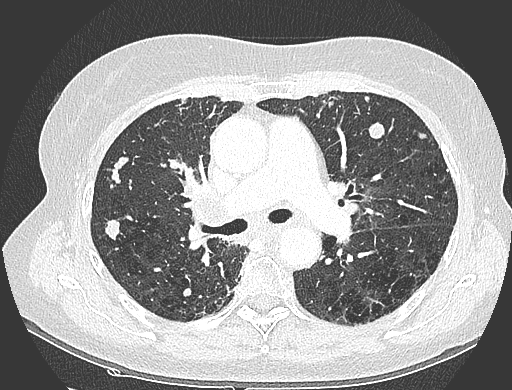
Chest CT, axial image, lung window settings.
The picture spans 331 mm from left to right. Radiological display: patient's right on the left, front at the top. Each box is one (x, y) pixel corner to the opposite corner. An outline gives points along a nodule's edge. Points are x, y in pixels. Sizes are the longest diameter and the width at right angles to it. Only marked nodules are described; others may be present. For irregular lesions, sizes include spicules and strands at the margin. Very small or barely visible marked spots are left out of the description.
{"findings": "This slice shows at least nine nodules. (1) Nodule, 14 by 11 mm, in the right mid lung, subpleural, outline 112,220 107,223 108,226 105,229 105,232 110,238 116,240 120,224 119,222. (2) 19 by 8 mm irregular nodule or cluster of touching nodules in the right lung, subpleural, outline 127,157 121,157 114,166 115,168 112,170 113,174 111,178 117,184 120,184 121,182 118,170 128,161. (3) 5 mm nodule in the right mid lung, surrounded by aerated lung, within (160, 163) to (167, 168). (4) 7 mm nodule in the right mid zone, surrounded by aerated lung, within (170, 160) to (178, 169). (5) Nodule, 7 by 5 mm, in the right mid lung, posterior, surrounded by aerated lung, within (183, 288) to (191, 296). (6) Nodule, 5 by 3 mm, in the left mid zone, anteriorly, peripheral, at (331, 104). (7) Nodule, 4 mm, in the left mid zone, anterior, at (367, 98). (8) 11 by 11 mm nodule in the left mid zone, anterior, surrounded by aerated lung, outline 379,123 373,125 369,130 369,133 373,138 380,138 382,135 384,135 384,130. (9) Nodule, 5 mm, in the left mid zone, anterior, within (420, 133) to (427, 138).", "impression": "Multiple pulmonary nodules in both lungs, up to 19 mm here."}